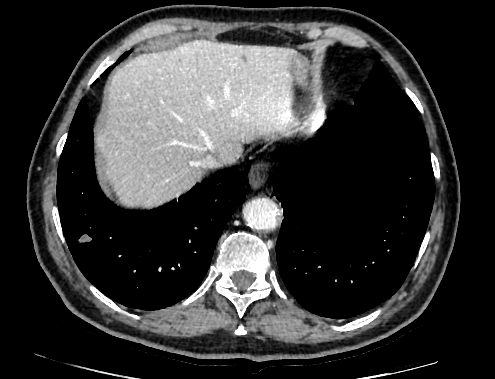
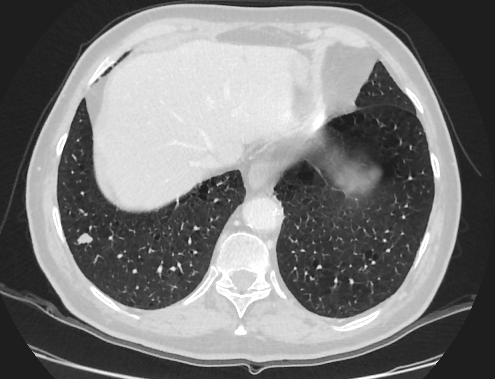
CT of the chest with intravenous contrast, transverse slice, mediastinal window, then lung window.
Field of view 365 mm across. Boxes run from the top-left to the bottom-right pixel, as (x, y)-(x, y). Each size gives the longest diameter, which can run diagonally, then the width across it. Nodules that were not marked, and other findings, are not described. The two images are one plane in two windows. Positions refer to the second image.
A solid nodule is seen in the right lower lobe, posteriorly, peripheral; it measures about 10 x 6 mm on this slice. It lies within (79, 235)-(92, 242).